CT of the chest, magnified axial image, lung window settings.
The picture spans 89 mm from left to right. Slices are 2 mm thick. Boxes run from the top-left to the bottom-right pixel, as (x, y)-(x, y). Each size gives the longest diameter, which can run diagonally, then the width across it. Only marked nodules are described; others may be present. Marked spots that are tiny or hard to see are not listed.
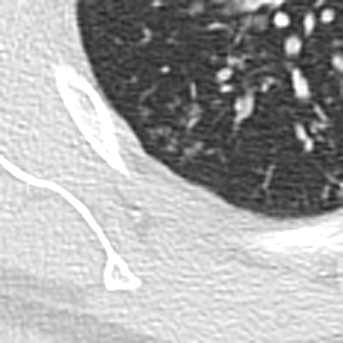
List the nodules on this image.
At least three nodules are seen on this slice. (1) 11 x 9 mm cluster of touching nodules or irregular nodule, close to the pleura, within (148, 116)-(188, 153). (2) Nodule, 5 mm, peripheral, within (186, 104)-(203, 117). (3) 7 x 5 mm nodule, peripheral, within (181, 142)-(208, 162).